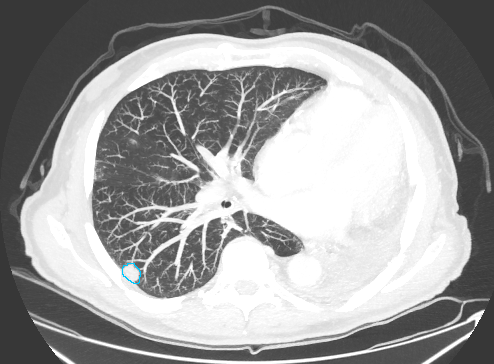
Thoracic CT, axial maximum intensity projection, 11 mm slab, lung window settings.
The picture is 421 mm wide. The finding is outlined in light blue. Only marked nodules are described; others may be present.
On this image: A solid pulmonary nodule is seen in the right lung, posteriorly; it measures about 18 by 12 mm on this projection.
Summary: Solid pulmonary nodule in the right lung, 18 mm.